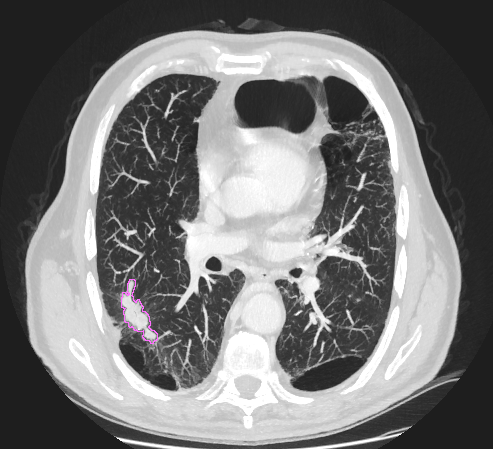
CT of the chest, axial maximum intensity projection, 9 mm slab, lung window.
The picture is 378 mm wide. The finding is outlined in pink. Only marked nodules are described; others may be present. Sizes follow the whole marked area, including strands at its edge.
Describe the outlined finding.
This projection shows a group of merging nodules or irregular mass of about 51 by 19 mm in the right mid lung, posterior.